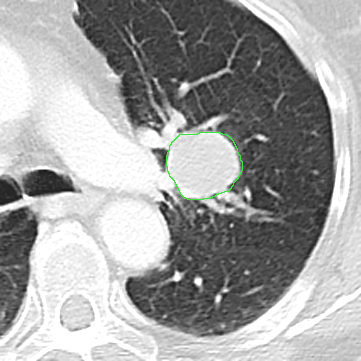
Chest CT, enlarged axial slice, lung window settings.
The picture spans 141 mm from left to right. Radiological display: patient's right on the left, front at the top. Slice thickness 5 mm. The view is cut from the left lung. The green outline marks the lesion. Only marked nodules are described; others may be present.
On this image: A solid lung mass is seen in the left lung; it measures about 29 by 26 mm on this slice.